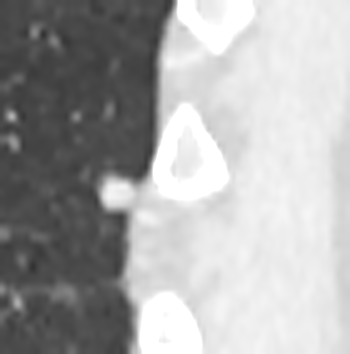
Thoracic CT, enlarged sagittal reformat, lung window settings.
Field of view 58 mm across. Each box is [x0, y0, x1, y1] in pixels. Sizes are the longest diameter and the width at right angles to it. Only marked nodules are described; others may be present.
FINDINGS: This plane shows a solid nodule of about 0.7 x 0.6 cm in the lung. It is dense throughout, with no ground-glass part. Position: [100, 173, 133, 210].
Conclusion: 0.7 cm solid nodule in the lung.